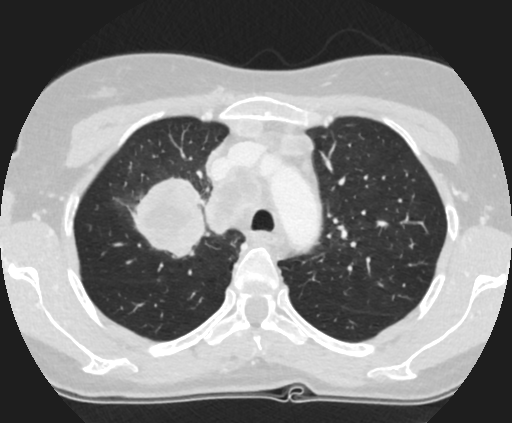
Chest CT with intravenous contrast, four axial slices from top to bottom, lung window (level -450, width 1500 HU).
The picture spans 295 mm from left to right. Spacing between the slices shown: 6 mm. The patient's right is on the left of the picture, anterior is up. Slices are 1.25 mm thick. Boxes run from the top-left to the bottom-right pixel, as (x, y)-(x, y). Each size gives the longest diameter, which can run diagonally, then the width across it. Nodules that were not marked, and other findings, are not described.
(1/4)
There is a solid mass in the right upper lobe, measuring about 4.8 x 4.2 cm. It is dense throughout, with no ground-glass part. It lies within (131, 177)-(204, 259).
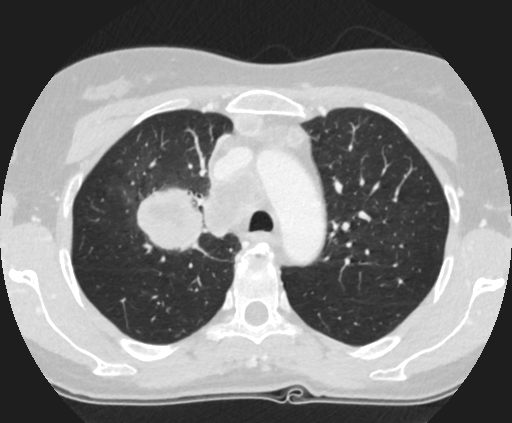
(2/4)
About 4.0 x 3.7 cm here. It lies within (137, 188)-(203, 252).
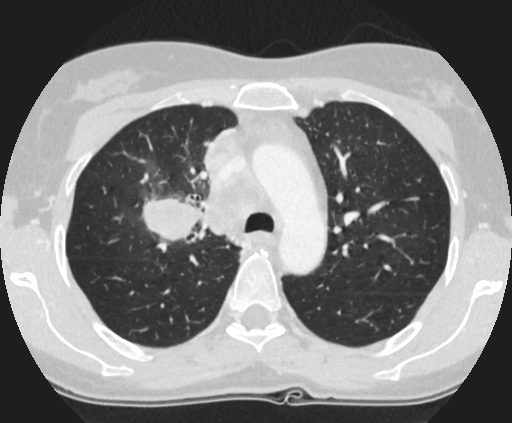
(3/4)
At this level it is about 3.4 x 2.6 cm. It is larger on the slices above. Location on the image: (143, 198)-(202, 242).
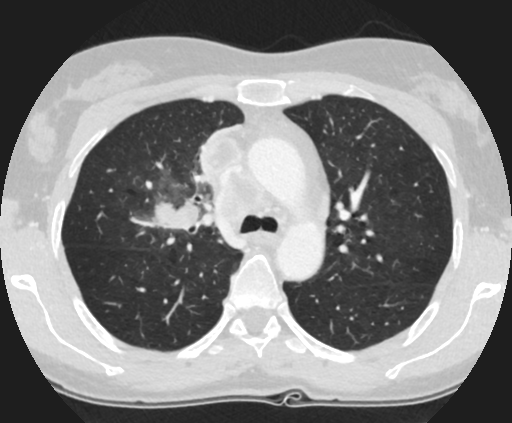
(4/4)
At this level it is about 2.9 x 1.9 cm. It is larger on the slices above. It lies within (151, 200)-(200, 230).
Conclusion: Solid mass in the right upper lobe, up to 4.8 cm on these images.